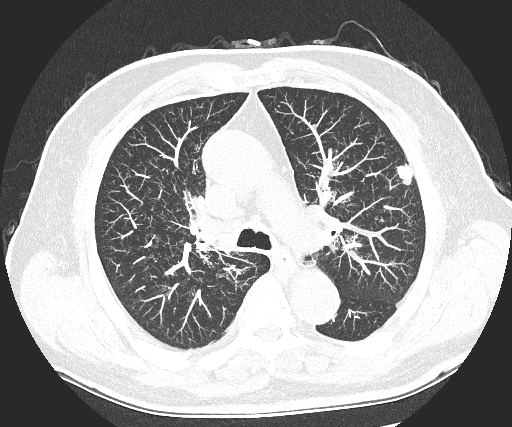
CT of the lungs, axial maximum intensity projection, 9 mm slab, lung window (level -550, width 1400 HU).
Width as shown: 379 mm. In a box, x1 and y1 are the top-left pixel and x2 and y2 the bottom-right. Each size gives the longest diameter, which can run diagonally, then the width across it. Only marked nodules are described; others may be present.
This projection shows a solid nodule of about 18 x 13 mm in the left lung. Location on the image: x1=396 y1=165 x2=413 y2=186.